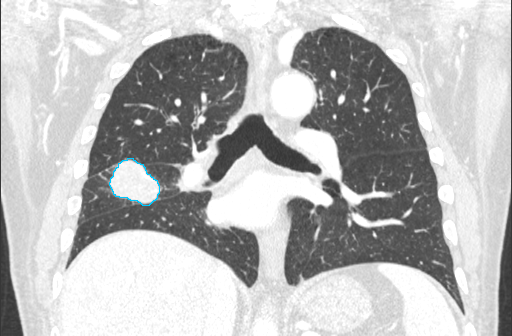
CT of the lungs, contrast-enhanced, coronal reconstruction, lung window settings.
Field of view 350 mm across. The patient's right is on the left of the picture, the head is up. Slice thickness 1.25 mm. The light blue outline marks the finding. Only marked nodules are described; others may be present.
There is a solid lung mass in the mid zone of the right lung, measuring about 34 x 29 mm. It is dense throughout, with no ground-glass part. A lung mass over 3 cm is treated as cancer until proven otherwise and usually needs PET/CT and tissue sampling.